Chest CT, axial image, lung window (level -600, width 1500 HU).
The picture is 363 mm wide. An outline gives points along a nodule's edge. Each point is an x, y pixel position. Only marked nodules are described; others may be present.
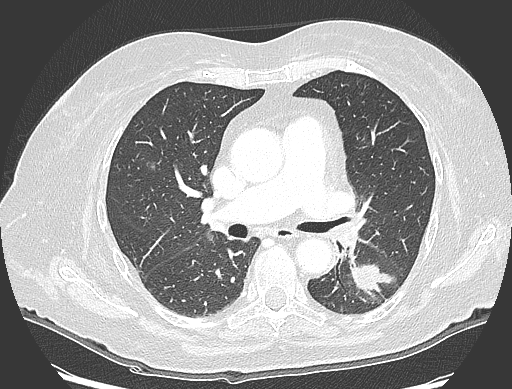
FINDINGS: A solid lung mass is seen in the left mid zone, posteriorly; it measures about 31 x 20 mm on this slice. Its outline runs through 351,266 352,274 356,284 360,289 365,291 380,292 377,286 378,283 391,283 392,277 387,274 384,274 381,268 377,265 366,265 361,268.